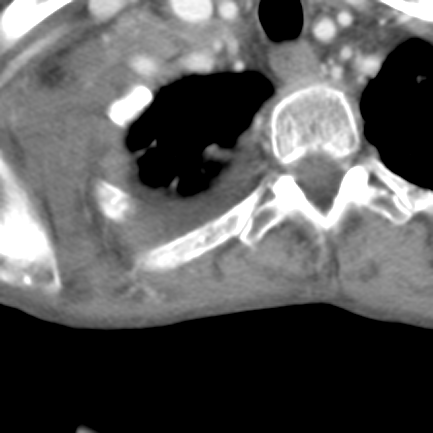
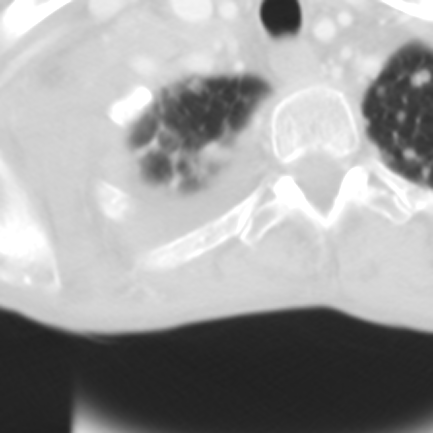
CT of the chest, transverse slice, magnified, shown in a soft-tissue window and a lung window.
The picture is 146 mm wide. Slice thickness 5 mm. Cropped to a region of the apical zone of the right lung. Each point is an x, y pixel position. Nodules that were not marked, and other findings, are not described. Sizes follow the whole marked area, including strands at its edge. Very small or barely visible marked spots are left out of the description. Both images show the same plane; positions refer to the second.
- Findings: At least eight nodules are seen on this slice. (1) 20 x 7 mm cluster of touching nodules or irregular nodule in the right lung, against the costal pleura, at (153, 148). (2) Irregular nodule or cluster of touching nodules, 14 x 7 mm, in the right lung, in contact with the chest wall pleura, at (198, 88). (3) Irregular nodule or cluster of touching nodules, 29 x 16 mm, in the apical zone of the right lung, at (202, 164). (4) Lung nodule, 4 mm, at (368, 123). (5) Lung nodule, 4 mm, subpleural, at (382, 92). (6) Lung nodule, 5 x 3 mm, at (395, 135). (7) Lung nodule, 4 mm, away from the chest wall, at (401, 114). (8) 3 mm lung nodule, at (405, 99).